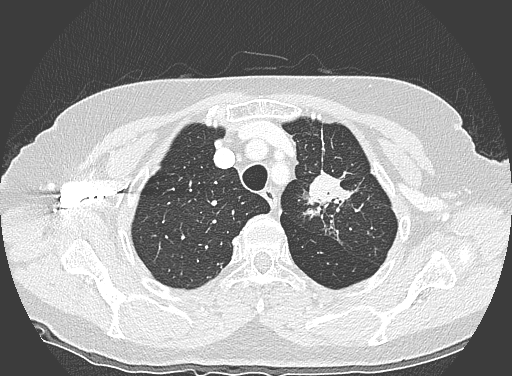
CT of the lungs with intravenous contrast, an overview slice, then enlarged views.
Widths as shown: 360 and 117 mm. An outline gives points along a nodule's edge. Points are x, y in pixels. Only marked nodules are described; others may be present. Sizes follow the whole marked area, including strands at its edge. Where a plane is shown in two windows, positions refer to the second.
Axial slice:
This slice shows an irregularly shaped solid mass of about 42 x 30 mm in the left upper zone. Its outline runs through 358,189 345,190 340,180 320,170 302,195 308,201 304,205 318,206 303,213 310,220 320,216 321,206 324,213 333,199 335,204 344,202.
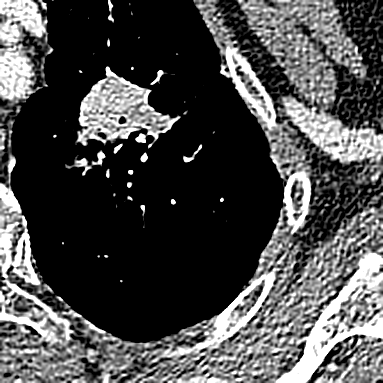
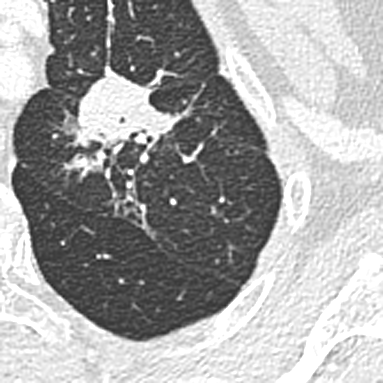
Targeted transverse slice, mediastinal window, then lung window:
It measures about 42 x 30 mm on this slice. Its edge follows 191,110 161,112 150,90 104,67 62,125 76,139 67,148 99,148 64,165 81,182 104,173 106,151 113,166 133,135 139,146 159,141.
Summary: Solid mass in the upper zone of the left lung, up to 42 mm on these images.